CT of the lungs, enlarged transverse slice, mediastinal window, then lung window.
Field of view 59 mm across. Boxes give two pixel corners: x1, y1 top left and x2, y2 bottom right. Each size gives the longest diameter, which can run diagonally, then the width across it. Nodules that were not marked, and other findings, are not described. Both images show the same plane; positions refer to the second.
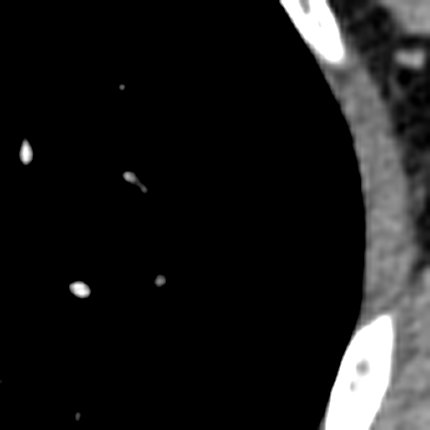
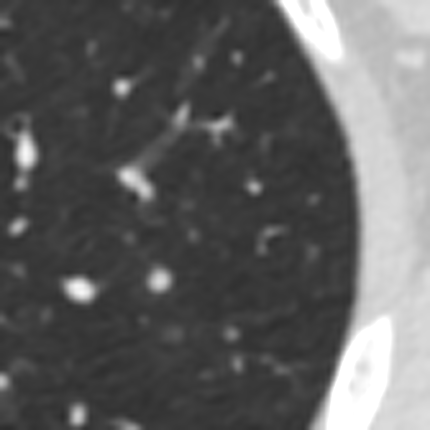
On this image: Nodule in the lung, surrounded by aerated lung, about 4 mm. Its bounding box is x1=149 y1=271 x2=178 y2=296.
Summary: 4 mm nodule in the lung.